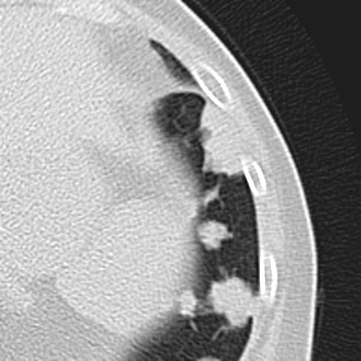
CT of the lungs, axial slice, magnified, lung window settings.
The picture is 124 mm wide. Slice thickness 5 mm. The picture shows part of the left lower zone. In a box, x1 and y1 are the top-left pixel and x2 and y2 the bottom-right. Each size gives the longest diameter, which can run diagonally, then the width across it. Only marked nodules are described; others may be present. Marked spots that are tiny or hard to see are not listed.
Description: At least three nodules are seen on this slice. (1) Nodule, 12 x 10 mm, in the left lung, within x1=201 y1=220 x2=233 y2=248. (2) Solid nodule, 28 x 12 mm, in the left lower lung, against the costal pleura, within x1=201 y1=101 x2=239 y2=176. (3) 19 x 16 mm solid nodule in the left lung, within x1=207 y1=277 x2=258 y2=328.
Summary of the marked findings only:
Multiple pulmonary nodules, up to 28 mm here.